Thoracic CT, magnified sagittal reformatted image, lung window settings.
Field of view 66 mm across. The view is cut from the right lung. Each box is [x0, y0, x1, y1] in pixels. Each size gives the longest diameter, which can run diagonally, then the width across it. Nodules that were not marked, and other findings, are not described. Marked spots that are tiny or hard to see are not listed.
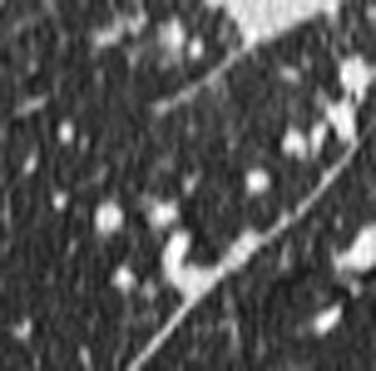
Findings: This plane shows a lung nodule of about 0.6 x 0.6 cm in the right lung. Position: [98, 200, 127, 233].
IMPRESSION: Lung nodule in the right lung, mean diameter 0.6 cm.